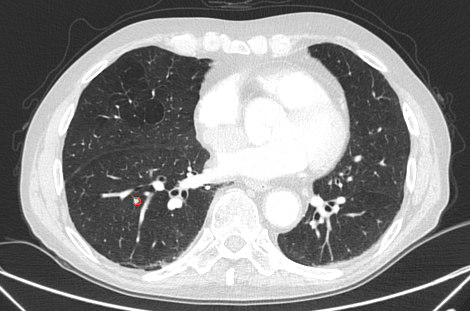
CT of the chest with intravenous contrast, axial slice, lung window settings.
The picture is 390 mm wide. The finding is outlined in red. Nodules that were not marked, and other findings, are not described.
FINDINGS: There is a nodule in the right lower lung, away from the chest wall, measuring about 0.6 x 0.5 cm.
Impression: 0.6 cm nodule in the right lower lung.